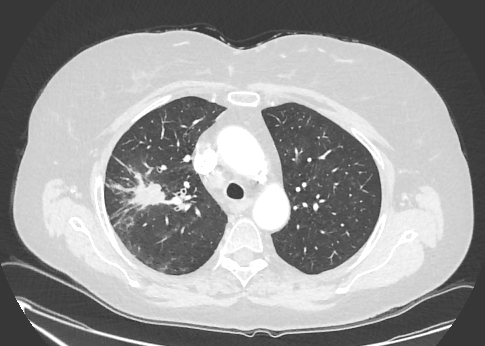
CT of the lungs, an overview slice, then enlarged views.
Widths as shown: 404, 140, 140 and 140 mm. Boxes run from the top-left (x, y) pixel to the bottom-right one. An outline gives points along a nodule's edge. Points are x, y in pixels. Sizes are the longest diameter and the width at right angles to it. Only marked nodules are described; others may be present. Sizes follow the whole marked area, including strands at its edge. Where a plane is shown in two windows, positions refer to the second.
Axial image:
This slice shows an irregularly shaped solid mass of about 40 x 27 mm in the right upper lobe, surrounded by aerated lung. It lies within (127, 173) to (172, 207).
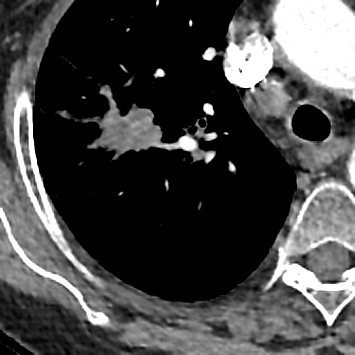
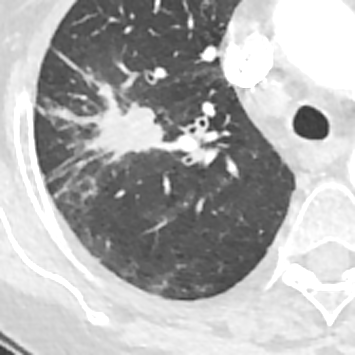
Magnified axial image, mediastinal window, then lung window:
The mass measures about 40 x 27 mm here. On the soft-tissue window it remains visible, about 40 HU. Its edge follows 83,119 103,130 88,147 114,149 115,157 128,149 179,145 160,140 147,108 134,104 121,116 107,85 99,90 110,108 100,120.
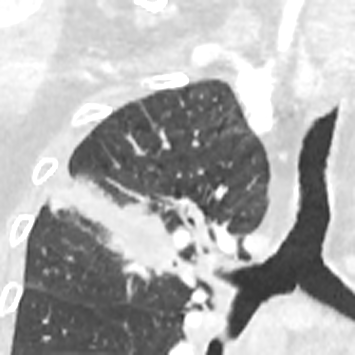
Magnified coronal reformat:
It measures about 64 x 21 mm on this plane. Its edge follows 48,182 52,208 76,205 100,221 128,259 182,271 157,216 94,196 92,184.
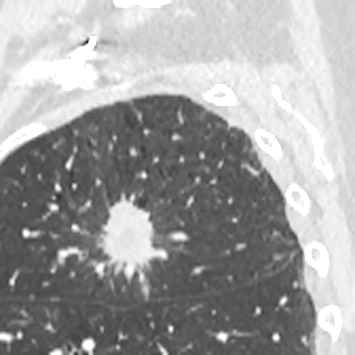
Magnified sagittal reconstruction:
The mass measures about 28 x 22 mm here. It lies within (106, 206) to (164, 262).
Summary: Solid mass in the right upper lobe, up to 64 mm on these images.